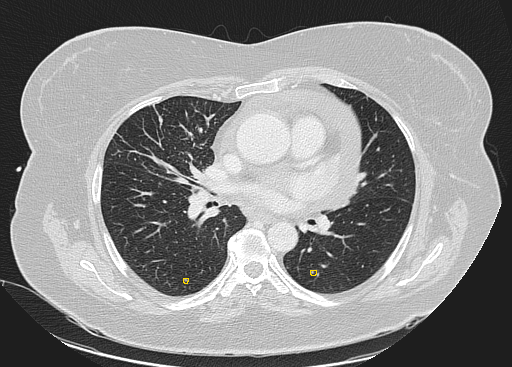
CT of the lungs with intravenous contrast, axial image, lung window (level -450, width 1500 HU).
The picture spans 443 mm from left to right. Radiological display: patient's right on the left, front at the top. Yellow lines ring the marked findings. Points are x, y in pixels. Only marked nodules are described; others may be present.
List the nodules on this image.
There are two pulmonary nodules on this slice. (1) Pulmonary nodule, 4 mm, in the right mid lung, posteriorly, at (185, 280). (2) 4 mm pulmonary nodule in the left mid lung, posteriorly, at (312, 272).